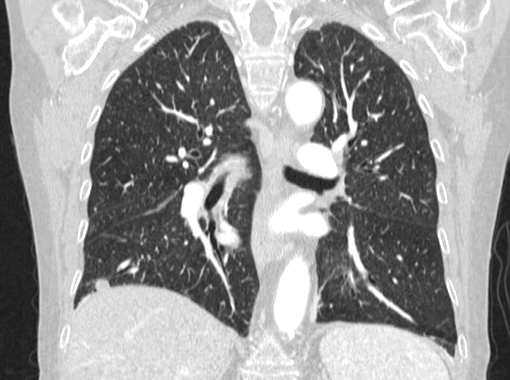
CT of the lungs with intravenous contrast, coronal reformat, lung window.
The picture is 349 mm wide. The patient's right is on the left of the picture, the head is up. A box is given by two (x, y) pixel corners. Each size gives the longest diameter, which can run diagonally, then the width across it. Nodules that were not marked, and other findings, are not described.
There is a solid nodule in the right lower lobe, measuring about 10 x 8 mm. It is dense throughout, with no ground-glass part. Location on the image: (95, 281)-(108, 291).